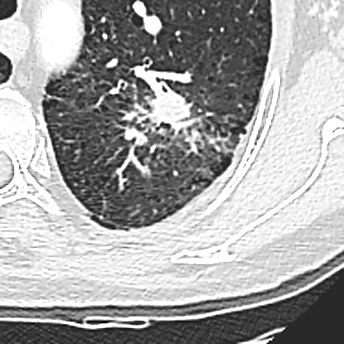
CT of the lungs, series of seven enlarged axial images, cranial to caudal, lung window settings.
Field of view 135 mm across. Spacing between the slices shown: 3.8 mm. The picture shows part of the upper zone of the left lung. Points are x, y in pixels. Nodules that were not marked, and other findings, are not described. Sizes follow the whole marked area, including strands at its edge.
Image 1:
There is a solid mass in the left upper zone, measuring about 18 x 15 mm. It is larger on the slices below.
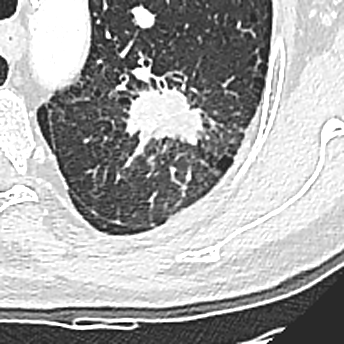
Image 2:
Lobulated or irregular solid mass in the upper zone of the left lung, about 36 x 30 mm.
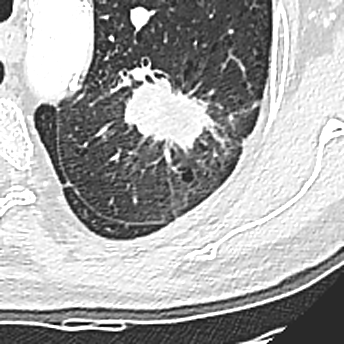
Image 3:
A solid mass is seen in the left upper lung; it measures about 36 x 27 mm on this slice. It is dense throughout, with no ground-glass part.
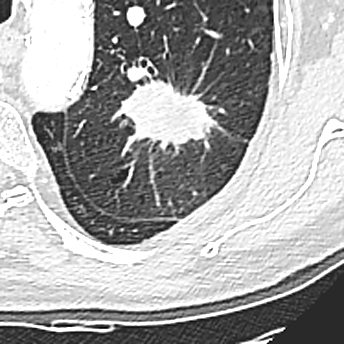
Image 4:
An irregularly shaped solid mass is seen in the left upper lung; it measures about 41 x 30 mm on this slice.
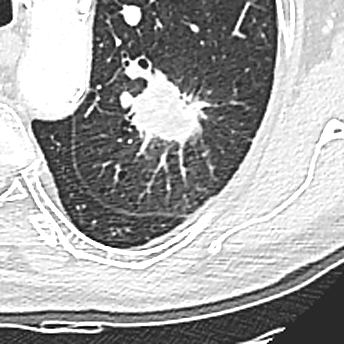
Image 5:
This slice shows a solid mass of about 33 x 31 mm in the upper zone of the left lung.
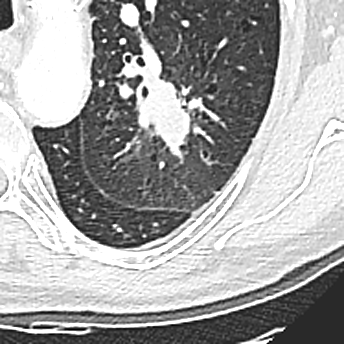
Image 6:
There is a solid mass in the left upper lung, measuring about 37 x 20 mm.
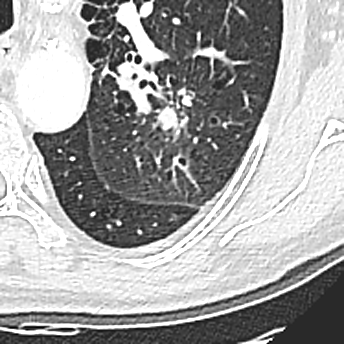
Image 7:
There is a solid mass in the upper zone of the left lung, measuring about 10 x 9 mm. It is larger on the slices above. Position: (168, 119).
Conclusion: Solid mass in the left upper lung, up to 41 mm on these images.